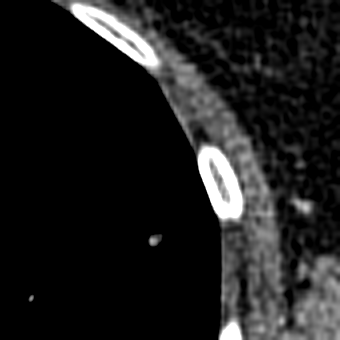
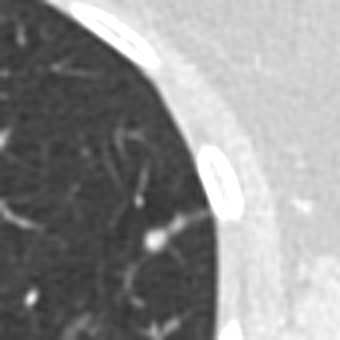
Chest CT, enlarged transverse slice, mediastinal window, then lung window.
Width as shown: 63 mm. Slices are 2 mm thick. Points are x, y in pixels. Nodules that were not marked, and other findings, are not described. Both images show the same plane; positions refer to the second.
- Findings: This slice shows a nodule of about 5 mm in the lung, close to the pleura.
- Appearance: It lies about 8 mm from the chest wall pleura.
- Position: (158, 242).
- Impression: 5 mm nodule in the lung.